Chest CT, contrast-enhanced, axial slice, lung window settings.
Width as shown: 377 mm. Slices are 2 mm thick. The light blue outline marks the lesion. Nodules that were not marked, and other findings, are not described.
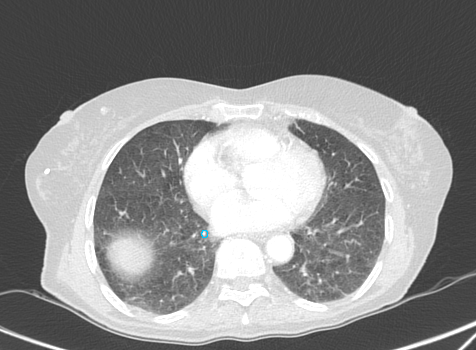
Findings: A nodule is seen in the right lower zone; it measures about 5 mm on this slice.
IMPRESSION: Lower zone of the right lung: nodule, mean diameter 4 mm.